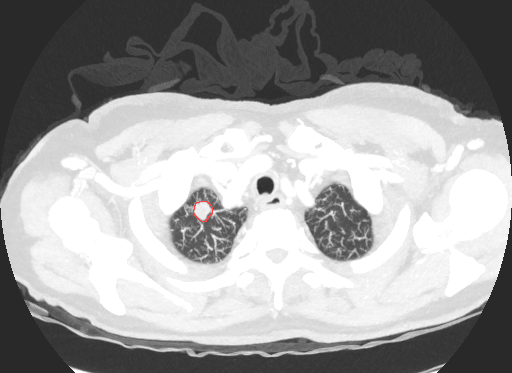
Chest CT with intravenous contrast, 12 mm axial MIP, lung window settings.
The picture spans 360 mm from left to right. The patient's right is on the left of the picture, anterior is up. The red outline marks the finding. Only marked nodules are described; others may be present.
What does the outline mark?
There is a solid nodule in the right upper lobe, measuring about 14 x 12 mm.